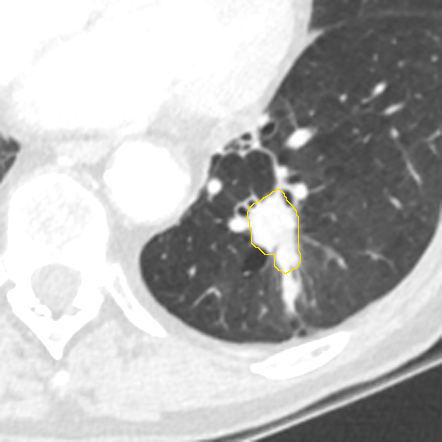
CT of the lungs, enlarged axial image, lung window (level -600, width 1500 HU).
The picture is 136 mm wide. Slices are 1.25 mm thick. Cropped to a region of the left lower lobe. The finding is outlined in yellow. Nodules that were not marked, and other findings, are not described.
There is a solid pulmonary nodule in the left lower lobe, surrounded by aerated lung, measuring about 2.5 x 1.4 cm. It is of uniform soft-tissue density and hides the vessels within it.